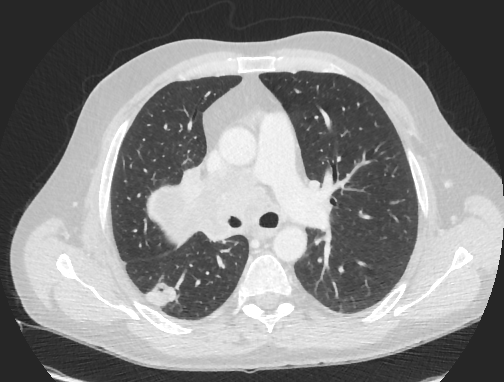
CT of the chest, contrast-enhanced, axial slice, lung window (level -500, width 1500 HU).
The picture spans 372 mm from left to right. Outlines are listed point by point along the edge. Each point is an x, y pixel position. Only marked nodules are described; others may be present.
Findings: Solid nodule in the right lung, posterior, about 17 x 12 mm. Its outline runs through 146,296 146,299 148,301 157,305 161,305 166,302 168,296 164,293 160,293 159,291 158,292 157,289.